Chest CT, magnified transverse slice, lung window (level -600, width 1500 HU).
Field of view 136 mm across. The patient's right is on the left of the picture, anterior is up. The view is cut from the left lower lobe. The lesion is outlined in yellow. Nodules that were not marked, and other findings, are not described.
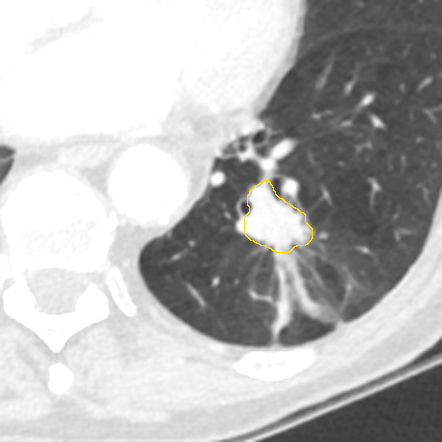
Solid nodule in the left lower lobe, surrounded by aerated lung, about 2.3 x 1.7 cm. It is of uniform soft-tissue density and hides the vessels within it.